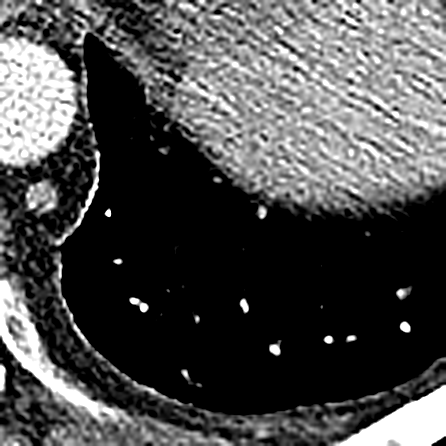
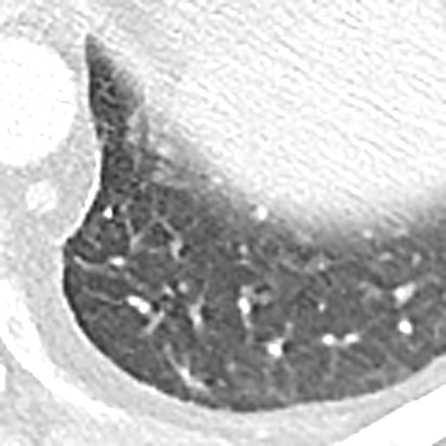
CT of the lungs, axial slice, magnified, shown in a soft-tissue window and a lung window.
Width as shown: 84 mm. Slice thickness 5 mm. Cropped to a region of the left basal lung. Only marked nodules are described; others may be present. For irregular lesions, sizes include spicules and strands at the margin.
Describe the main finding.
This slice shows an irregular nodule or cluster of touching nodules of about 19 x 10 mm in the basal zone of the left lung.